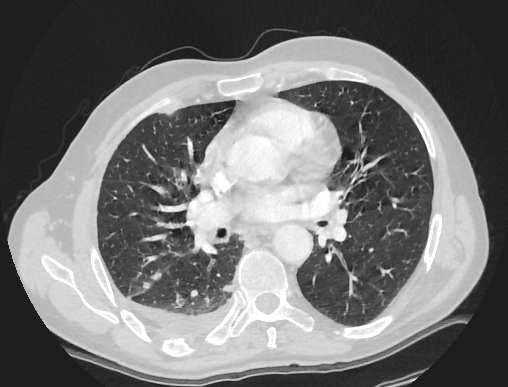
Chest CT, contrast-enhanced, transverse slice, lung window (level -450, width 1500 HU).
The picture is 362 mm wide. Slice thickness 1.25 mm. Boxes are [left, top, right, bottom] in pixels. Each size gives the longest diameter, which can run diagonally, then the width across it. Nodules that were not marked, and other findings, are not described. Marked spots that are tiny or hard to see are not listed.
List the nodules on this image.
At least two nodules are seen on this slice. (1) 6 mm lung nodule in the right lung, posterior, within [143, 282, 151, 289]. (2) 9 by 6 mm solid lung nodule in the right mid lung, posteriorly, within [150, 273, 162, 281].